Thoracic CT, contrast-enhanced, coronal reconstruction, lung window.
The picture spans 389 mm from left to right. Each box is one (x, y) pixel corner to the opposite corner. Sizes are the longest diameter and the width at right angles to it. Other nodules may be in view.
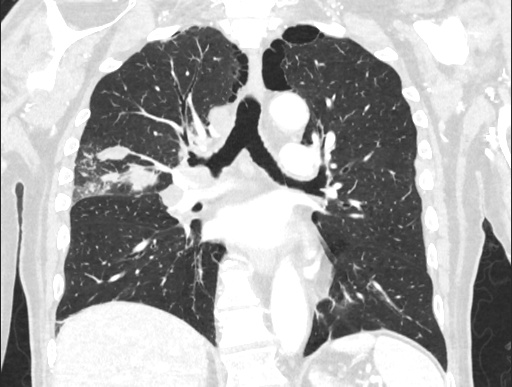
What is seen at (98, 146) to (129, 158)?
Solid lung nodule in the right lung, about 2.4 x 1.0 cm. It is dense throughout, with no ground-glass part.